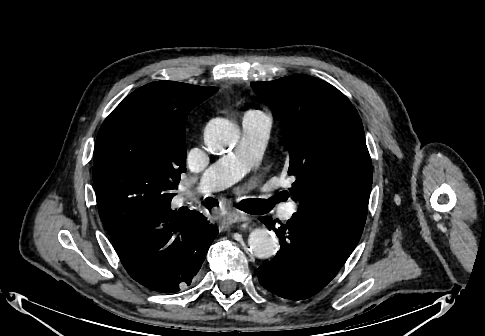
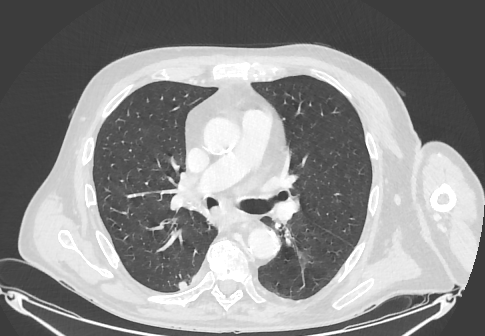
CT of the chest, contrast-enhanced, axial image, shown in a soft-tissue window and a lung window.
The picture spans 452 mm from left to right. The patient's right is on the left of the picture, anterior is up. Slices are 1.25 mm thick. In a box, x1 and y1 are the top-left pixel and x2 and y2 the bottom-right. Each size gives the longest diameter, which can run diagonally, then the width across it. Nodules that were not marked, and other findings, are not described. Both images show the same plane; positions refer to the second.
- Findings: This slice shows a solid nodule of about 1.0 x 0.8 cm in the mid zone of the right lung, posteriorly.
- Appearance: It is dense throughout, with no ground-glass part.
- Position: Its bounding box is x1=178 y1=281 x2=187 y2=290.
- Impression: Solid nodule in the right mid zone, 1.0 cm.